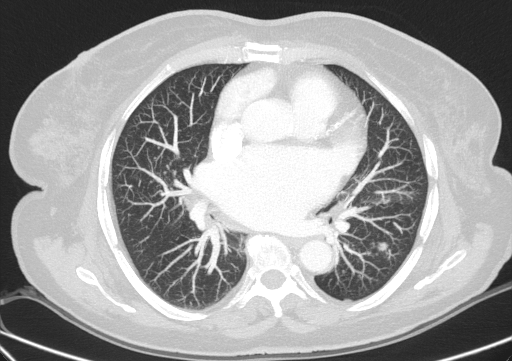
CT of the lungs, axial MIP over 11 mm, lung window.
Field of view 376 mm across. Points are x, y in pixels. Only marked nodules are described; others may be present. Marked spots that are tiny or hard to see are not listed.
- Findings: There is a solid lung nodule in the left mid lung, posterior, measuring about 9 by 7 mm.
- Position: It lies at (383, 247).
- Impression: Mid zone of the left lung: solid lung nodule, 8 mm in average diameter.